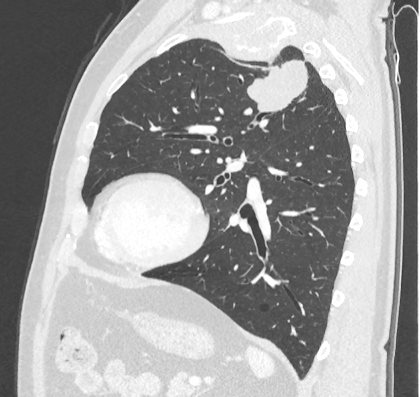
Thoracic CT with intravenous contrast, sagittal reformat, lung window (level -600, width 1600 HU).
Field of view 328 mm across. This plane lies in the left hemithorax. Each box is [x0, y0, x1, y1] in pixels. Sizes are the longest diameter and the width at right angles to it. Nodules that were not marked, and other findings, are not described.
{"findings": "Solid mass in the left upper lung, posterior, about 51 by 33 mm.", "position": "It lies within [248, 60, 306, 110].", "impression": "Left upper lung: solid mass, 51 mm."}